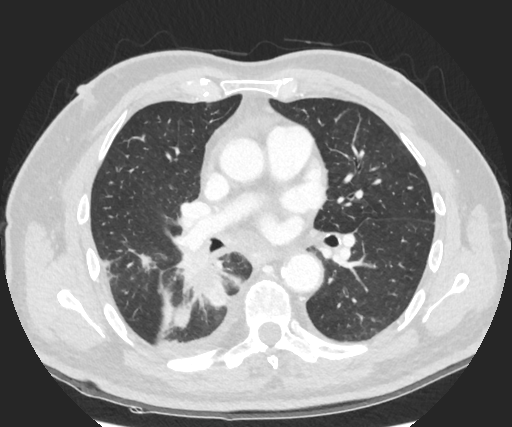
Thoracic CT, whole-chest slice followed by magnified views.
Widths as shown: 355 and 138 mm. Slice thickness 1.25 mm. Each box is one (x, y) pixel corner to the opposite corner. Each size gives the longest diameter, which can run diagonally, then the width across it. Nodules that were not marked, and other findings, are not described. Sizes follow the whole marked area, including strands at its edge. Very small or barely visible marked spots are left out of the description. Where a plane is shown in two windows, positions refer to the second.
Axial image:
This slice shows a group of merging nodules or irregular mass of about 8.5 x 6.4 cm in the right mid lung, posterior. Its bounding box is (157, 242) to (244, 351).
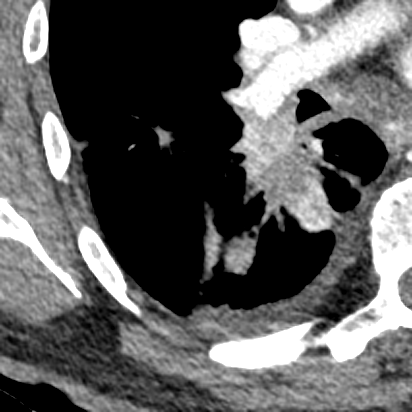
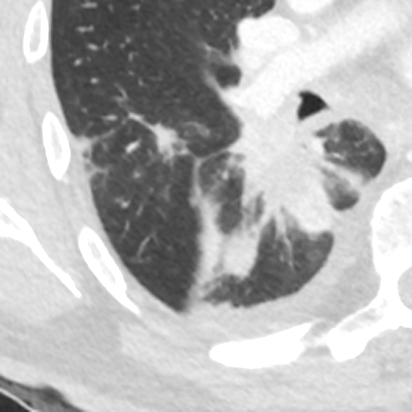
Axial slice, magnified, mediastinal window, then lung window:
There is a group of merging nodules or irregular mass in the lung, measuring about 8.5 x 6.4 cm. Its bounding box is (188, 100) to (369, 326).
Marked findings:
Solid mass in the right mid lung, up to 8.5 cm on these images.